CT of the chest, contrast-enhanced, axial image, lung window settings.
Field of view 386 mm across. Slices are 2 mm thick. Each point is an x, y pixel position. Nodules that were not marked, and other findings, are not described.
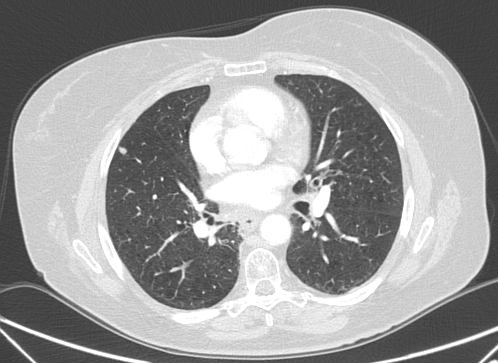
Pulmonary nodule in the right mid lung, about 0.6 x 0.4 cm. Location on the image: (123, 151).